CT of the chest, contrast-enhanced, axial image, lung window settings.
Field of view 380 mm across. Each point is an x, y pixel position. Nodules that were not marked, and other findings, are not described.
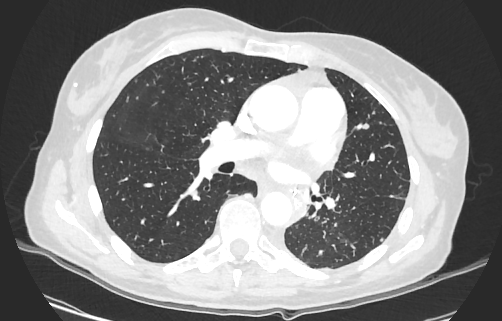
- Findings: Three nodules are seen on this slice. (1) Nodule, 3 mm, in the mid zone of the right lung, anterior, at (137, 98). (2) 2 mm nodule in the right mid zone, anterior, at (147, 85). (3) Nodule, 5 mm, in the mid zone of the left lung, away from the chest wall, at (366, 126).
- Impression: Multiple pulmonary nodules in both lungs, up to 5 mm here.